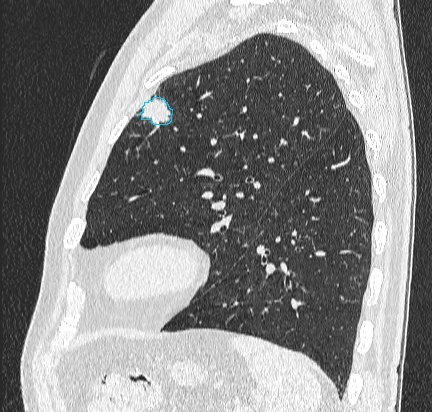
Thoracic CT, sagittal reformat, lung window (level -550, width 1400 HU).
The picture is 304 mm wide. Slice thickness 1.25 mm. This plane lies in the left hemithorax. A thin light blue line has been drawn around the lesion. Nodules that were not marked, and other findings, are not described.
Description: A solid nodule is seen in the left upper lobe, anteriorly; it measures about 22 x 19 mm on this plane. It is of uniform soft-tissue density and hides the vessels within it.
Impression: Left upper lobe: solid nodule, 22 mm.